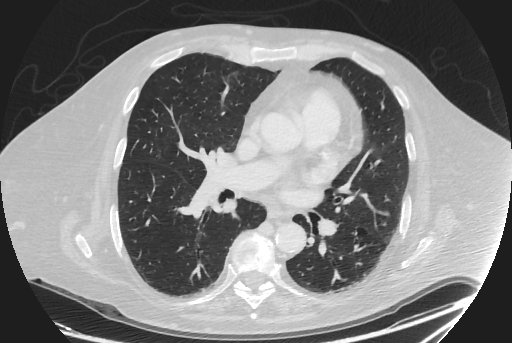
CT of the lungs, contrast-enhanced, series of three axial images, cranial to caudal, lung window (level -450, width 1500 HU).
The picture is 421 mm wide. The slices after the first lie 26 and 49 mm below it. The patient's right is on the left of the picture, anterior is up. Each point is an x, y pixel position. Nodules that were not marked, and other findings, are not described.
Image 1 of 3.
No nodule is recorded at this level.
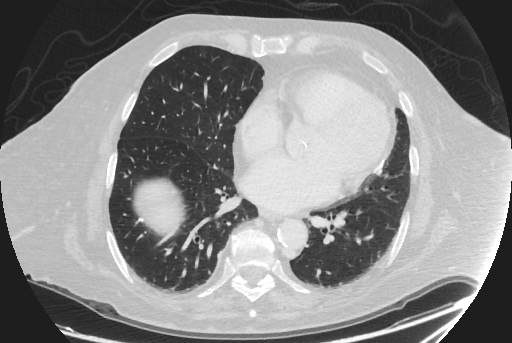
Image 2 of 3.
Lung nodule in the right lung, about 0.5 x 0.4 cm. It lies at (141, 219).
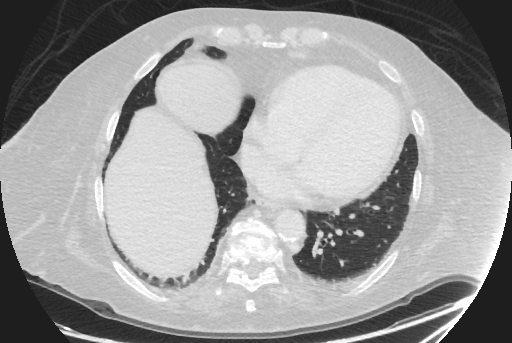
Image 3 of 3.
No marked nodule on this slice.
Impression: Lung nodule in the right lung, up to 0.5 cm on these images.